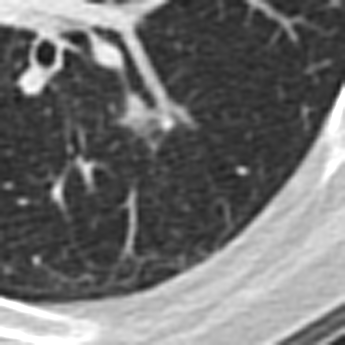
CT of the chest, series of four magnified axial images, cranial to caudal, lung window (level -450, width 1500 HU).
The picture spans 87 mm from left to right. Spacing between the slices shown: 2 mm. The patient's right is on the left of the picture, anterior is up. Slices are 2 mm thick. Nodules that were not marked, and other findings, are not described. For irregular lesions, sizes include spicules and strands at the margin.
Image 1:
A solid lesion is seen in the lung; it measures about 11 x 8 mm on this slice.
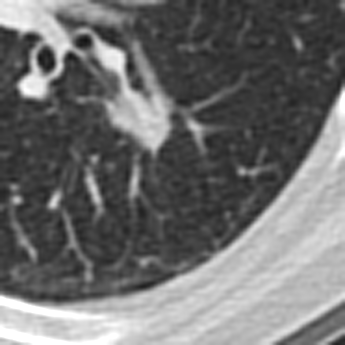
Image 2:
Solid lesion in the lung, surrounded by aerated lung, about 18 x 16 mm.
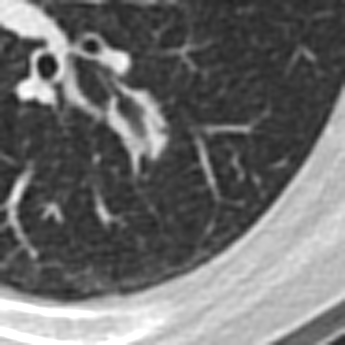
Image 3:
A solid lesion is seen in the lung, away from the chest wall; it measures about 18 x 13 mm on this slice.
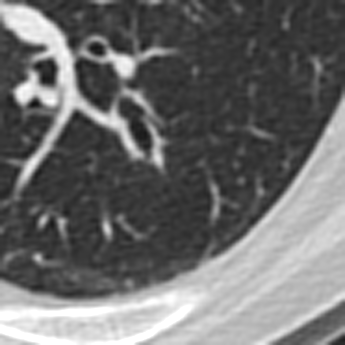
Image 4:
There is a solid lesion in the lung, measuring about 22 x 11 mm.
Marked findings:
Solid lesion in the lung, up to 22 mm on these images.